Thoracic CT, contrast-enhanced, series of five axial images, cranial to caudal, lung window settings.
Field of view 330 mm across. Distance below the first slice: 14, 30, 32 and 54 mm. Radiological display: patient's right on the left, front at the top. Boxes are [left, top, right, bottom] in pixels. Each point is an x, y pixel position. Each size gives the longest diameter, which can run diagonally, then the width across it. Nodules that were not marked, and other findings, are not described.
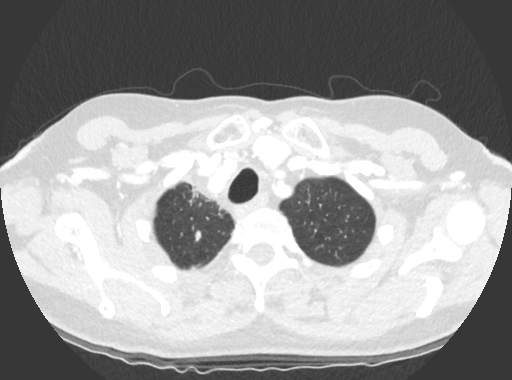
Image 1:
Solid nodule in the apical zone of the right lung, about 8 by 5 mm. Its bounding box is [194, 230, 201, 241].
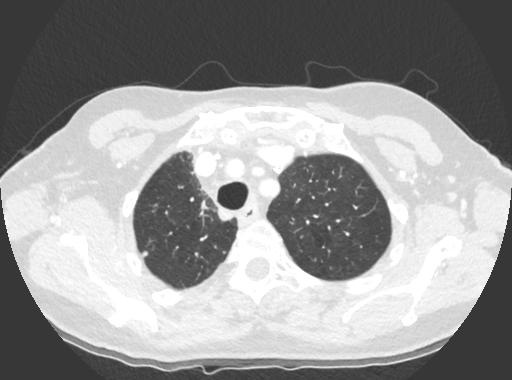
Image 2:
There are two pulmonary nodules on this slice. (1) Nodule, 5 mm, in the right apical lung, within [142, 250, 148, 257]. (2) 12 by 7 mm solid nodule in the right apical zone, abutting the mediastinal or hilar structures, within [217, 209, 233, 221].
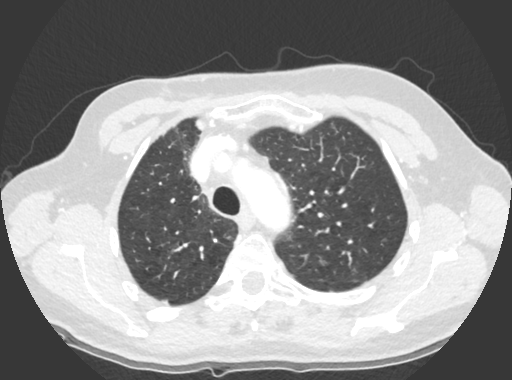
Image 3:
There is a nodule in the right upper lung, anteriorly, measuring about 7 by 5 mm. Its bounding box is [195, 120, 202, 130].
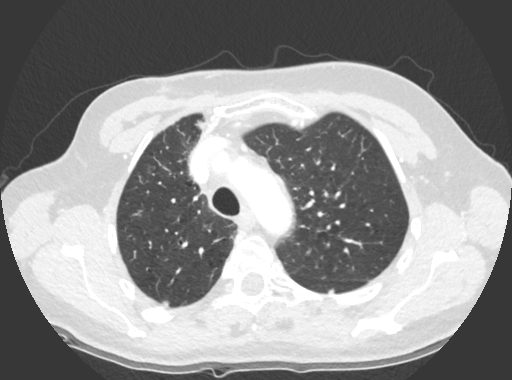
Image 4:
Three nodules are seen on this slice. (1) Nodule, 5 mm, in the right upper zone, posteriorly, in contact with the chest wall pleura, within [162, 300, 169, 306]. (2) 8 by 6 mm nodule in the upper zone of the right lung, anteriorly, within [195, 120, 205, 130]. (3) 4 mm nodule in the left upper lung, posterior, within [328, 289, 334, 293].
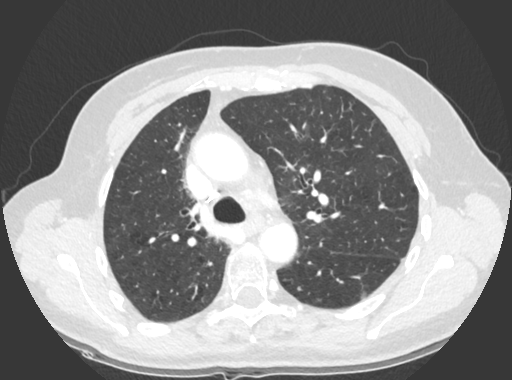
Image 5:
A nodule is seen in the left upper zone, posteriorly, peripheral; it measures about 4 mm on this slice. It lies about 9 mm from the chest wall pleura. Position: (299, 288).
IMPRESSION: Multiple pulmonary nodules in both lungs.